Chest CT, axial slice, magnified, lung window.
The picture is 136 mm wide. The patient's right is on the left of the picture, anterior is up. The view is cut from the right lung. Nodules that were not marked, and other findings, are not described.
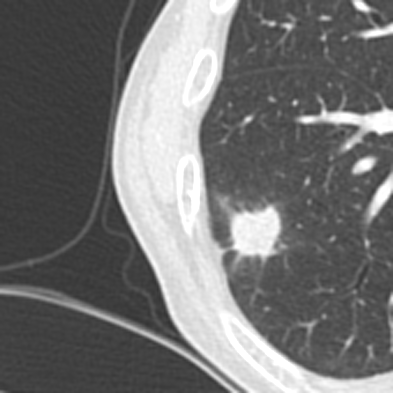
On this image: A solid nodule is seen in the right lung; it measures about 22 x 20 mm on this slice.
Summary: 22 mm solid nodule in the right lung.